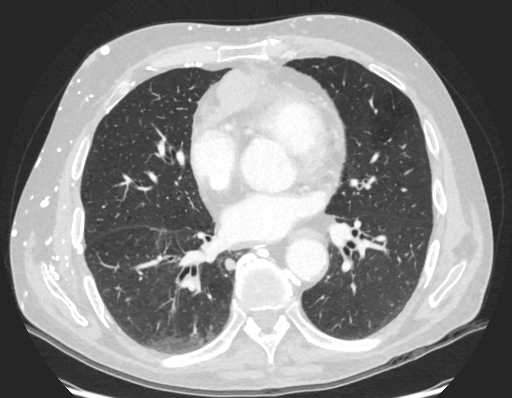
CT of the lungs, axial slice, lung window.
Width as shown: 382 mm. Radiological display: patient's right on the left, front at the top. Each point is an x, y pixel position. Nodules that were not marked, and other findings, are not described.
A solid nodule is seen in the right lung; it measures about 0.8 x 0.7 cm on this slice. Location on the image: (230, 264).